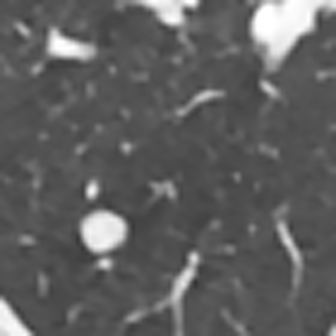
CT of the lungs, magnified axial image, lung window.
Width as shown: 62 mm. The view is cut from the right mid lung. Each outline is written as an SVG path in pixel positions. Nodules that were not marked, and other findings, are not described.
There is a round solid pulmonary nodule in the mid zone of the right lung, surrounded by aerated lung, measuring about 10 by 9 mm. Its outline runs through M110 211H95L82 223V242L94 258L117 253L128 242L131 225Z.